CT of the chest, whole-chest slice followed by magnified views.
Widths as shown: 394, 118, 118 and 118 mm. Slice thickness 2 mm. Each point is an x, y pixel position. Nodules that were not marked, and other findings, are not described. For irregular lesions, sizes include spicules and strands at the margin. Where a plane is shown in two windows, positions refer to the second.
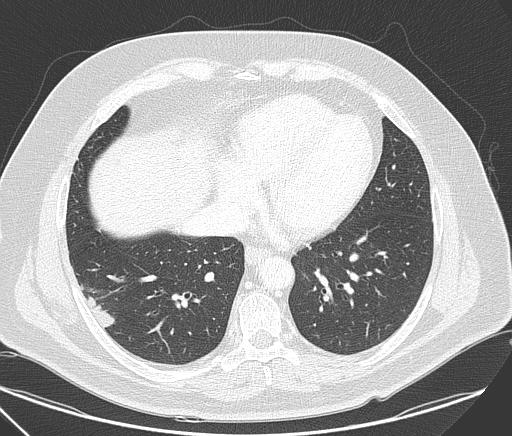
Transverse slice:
This slice shows a solid mass of about 3.0 x 1.2 cm in the right lower lobe, posteriorly, against the costal pleura. It lies at (104, 317).
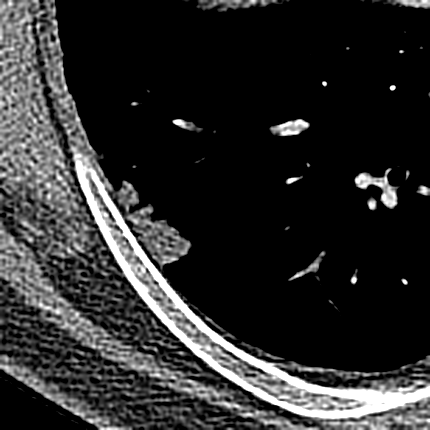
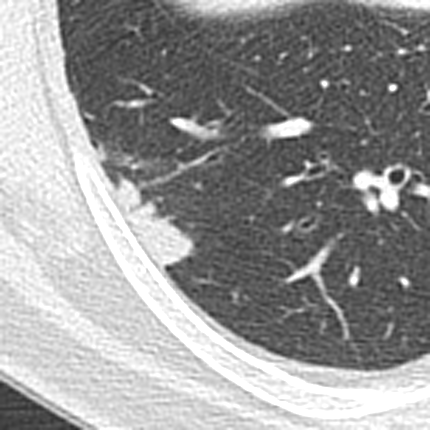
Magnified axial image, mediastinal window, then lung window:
A solid mass is seen in the right lower lobe, against the costal pleura; it measures about 3.0 x 1.2 cm on this slice.
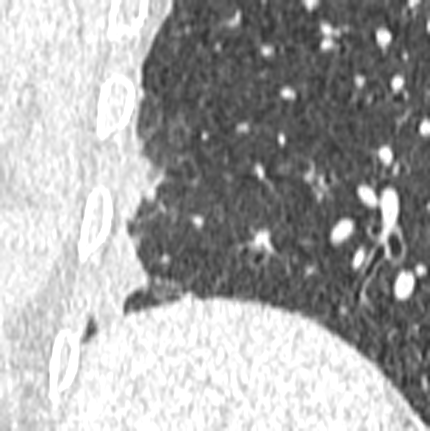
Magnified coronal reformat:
An elongated, band-like lesion is seen in the right lower lobe; it measures about 5.3 x 1.4 cm on this plane.
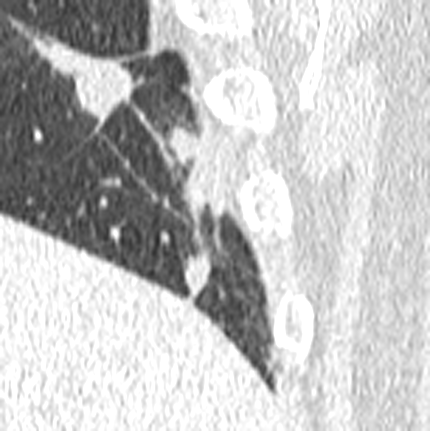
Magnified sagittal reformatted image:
Two lesions are seen on this plane. (1) Solid nodule, 3.2 x 1.8 cm, in the right lung, at (102, 84). (2) 4.6 x 1.6 cm solid mass in the right lower lobe, at (202, 186).
Summary: These slices show two lesions in the right lung.